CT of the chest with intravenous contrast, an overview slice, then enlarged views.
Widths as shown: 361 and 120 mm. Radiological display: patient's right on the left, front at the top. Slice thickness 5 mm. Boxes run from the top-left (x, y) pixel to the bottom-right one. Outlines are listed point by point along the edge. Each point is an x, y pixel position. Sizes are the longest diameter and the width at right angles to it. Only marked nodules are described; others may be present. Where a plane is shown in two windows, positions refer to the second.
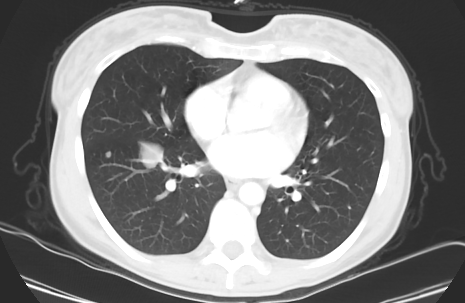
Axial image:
Two nodules are seen on this slice. (1) 5 mm nodule in the right lung, surrounded by aerated lung, within (105, 152) to (111, 158). (2) Solid nodule, 23 x 20 mm, in the right lung, surrounded by aerated lung, outline 141,142 140,144 141,160 145,167 151,169 154,168 162,160 163,147 156,143.
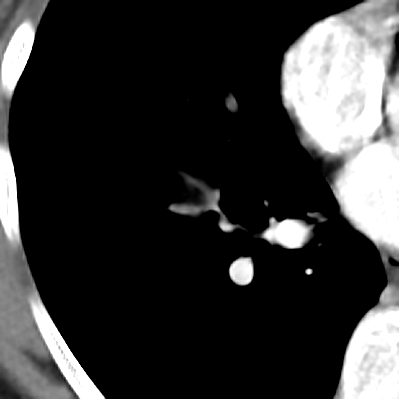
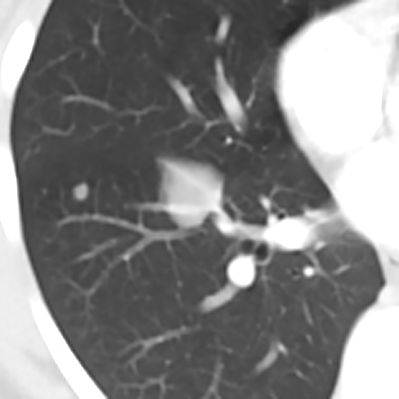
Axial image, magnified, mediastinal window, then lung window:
There are two pulmonary nodules on this slice. (1) 5 mm nodule, surrounded by aerated lung, outline 82,185 73,193 78,202 83,202 89,196 89,191. (2) Solid nodule, 23 x 20 mm, surrounded by aerated lung, outline 166,160 162,166 165,207 177,226 191,230 199,228 220,207 223,174 218,168 204,162.
Impression: These slices show multiple nodules in the right lung.